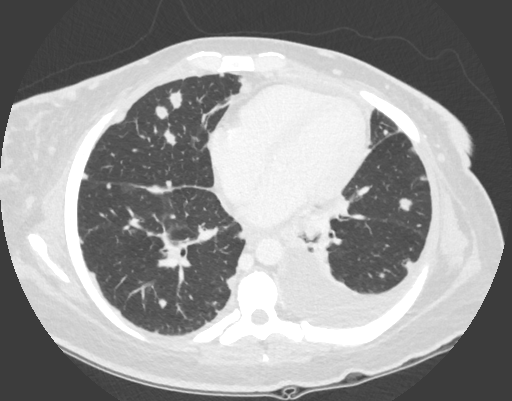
Thoracic CT, six axial slices from top to bottom, lung window (level -600, width 1600 HU).
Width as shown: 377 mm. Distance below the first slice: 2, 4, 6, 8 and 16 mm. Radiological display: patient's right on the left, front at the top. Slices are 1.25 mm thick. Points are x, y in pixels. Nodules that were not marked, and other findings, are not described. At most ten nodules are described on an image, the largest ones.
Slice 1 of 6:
This slice shows at least 11 nodules. (1) 12 by 11 mm nodule in the lower zone of the right lung, anterior, at (162, 112). (2) Nodule, 9 by 7 mm, in the right lower lung, posterior, away from the chest wall, at (163, 303). (3) Nodule, 13 by 8 mm, in the right lower zone, anterior, at (169, 135). (4) Nodule, 15 by 10 mm, in the right lower zone, anteriorly, peripheral, at (176, 99). (5) 12 by 6 mm nodule in the right lower lung, posteriorly, at (230, 282). (6) 6 mm nodule, at (242, 235). (7) Nodule, 5 mm, in the left basal lung, posterior, at (382, 276). (8) Nodule, 10 by 9 mm, in the left basal zone, at (404, 202). (9) 7 by 5 mm nodule in the left basal lung, posterior, at (410, 263). (10) Nodule, 5 mm, in the left basal lung, against the costal pleura, at (423, 178).
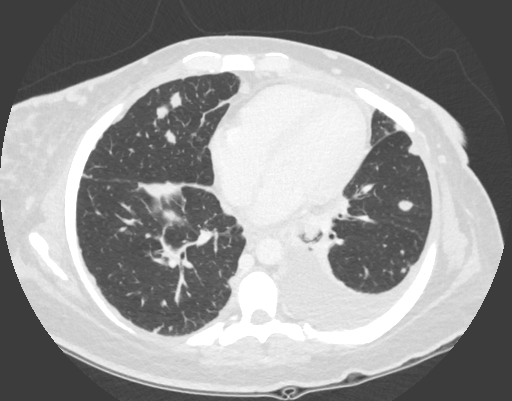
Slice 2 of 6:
There are nine pulmonary nodules on this slice. (1) Nodule, 12 by 11 mm, in the right lower lung, anteriorly, at (162, 111). (2) 13 by 10 mm nodule in the lower zone of the right lung, away from the chest wall, at (170, 216). (3) 12 by 7 mm nodule in the right lower zone, anterior, at (170, 135). (4) 5 mm nodule in the right lower zone, posterior, peripheral, at (171, 328). (5) 13 by 8 mm nodule in the lower zone of the right lung, anterior, subpleural, at (176, 102). (6) 6 by 3 mm nodule in the left basal zone, posterior, peripheral, at (403, 251). (7) 4 mm nodule in the basal zone of the left lung, posteriorly, at (403, 270). (8) Nodule, 13 by 10 mm, in the left basal zone, at (405, 206). (9) Nodule, 11 by 8 mm, in the left basal lung, anterior, abutting the pleura, at (412, 151).
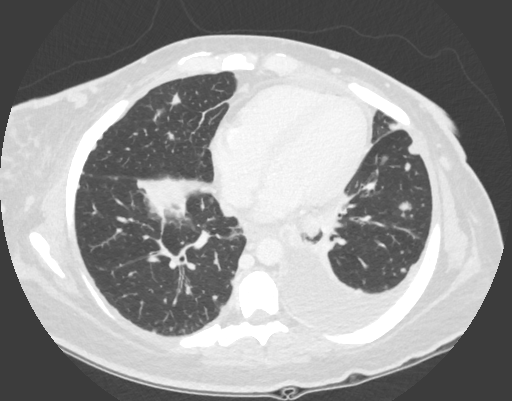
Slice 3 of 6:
Nine nodules are seen on this slice. (1) 7 by 4 mm nodule in the right lower lung, anterior, at (171, 137). (2) 9 by 7 mm nodule in the right lower zone, anterior, at (176, 99). (3) 10 by 5 mm nodule in the lower zone of the right lung, posteriorly, away from the chest wall, at (189, 291). (4) Nodule, 6 mm, in the lower zone of the right lung, posterior, at (215, 297). (5) 9 by 6 mm nodule in the basal zone of the left lung, anterior, abutting the pleura, at (393, 127). (6) Nodule, 5 mm, in the left basal zone, posteriorly, at (404, 269). (7) 9 mm nodule in the basal zone of the left lung, at (405, 206). (8) Nodule, 10 by 6 mm, in the left basal zone, peripheral, at (408, 165). (9) 11 by 9 mm nodule in the left basal zone, anteriorly, abutting the pleura, at (410, 148).
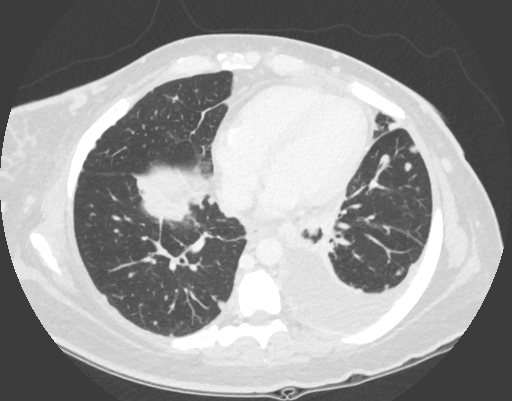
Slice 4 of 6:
This slice shows seven pulmonary nodules. (1) 4 mm nodule in the right lower zone, posterior, peripheral, at (155, 323). (2) 5 mm nodule in the right lower lung, anterior, at (176, 98). (3) Nodule, 7 by 5 mm, in the right lower lung, posterior, at (222, 304). (4) Nodule, 9 by 7 mm, in the left basal zone, anterior, at (385, 160). (5) Nodule, 7 by 4 mm, in the left basal zone, posteriorly, at (398, 273). (6) Nodule, 7 mm, in the basal zone of the left lung, close to the pleura, at (408, 166). (7) Nodule, 6 mm, in the left basal lung, anterior, at (412, 149).
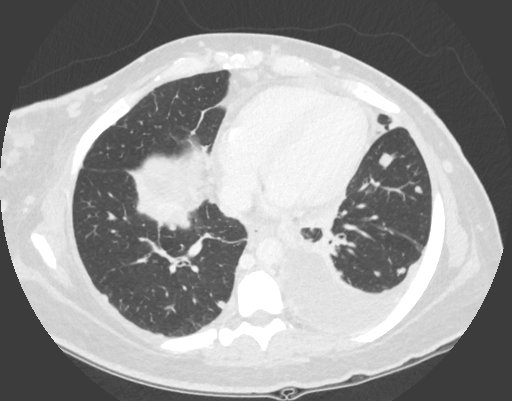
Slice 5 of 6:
There are five pulmonary nodules on this slice. (1) 7 mm nodule in the lower zone of the right lung, posterior, at (221, 303). (2) 5 mm nodule in the left basal lung, posteriorly, at (376, 273). (3) 12 by 10 mm nodule in the left basal zone, anteriorly, away from the chest wall, at (386, 159). (4) Nodule, 7 by 5 mm, in the basal zone of the left lung, posterior, at (401, 271). (5) Nodule, 8 by 6 mm, in the left basal lung, close to the pleura, at (418, 189).
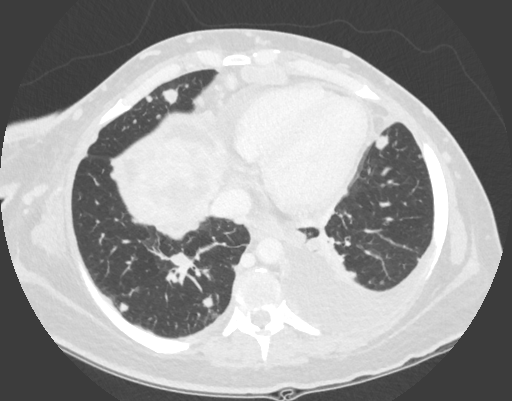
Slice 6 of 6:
There are seven pulmonary nodules on this slice. (1) Nodule, 9 by 7 mm, in the right lower lung, posteriorly, at (123, 307). (2) Nodule, 5 mm, in the right lower lung, anterior, abutting the pleura, at (149, 98). (3) 5 by 3 mm nodule in the right lower zone, anterior, at (159, 117). (4) 14 by 13 mm nodule in the right lower lung, anteriorly, close to the pleura, at (171, 96). (5) 10 by 8 mm nodule in the lower zone of the right lung, posterior, at (208, 301). (6) 8 by 5 mm nodule in the left basal lung, posteriorly, at (352, 274). (7) 10 by 9 mm nodule in the left basal lung, anteriorly, at (382, 143).
Conclusion: Multiple pulmonary nodules in both lungs.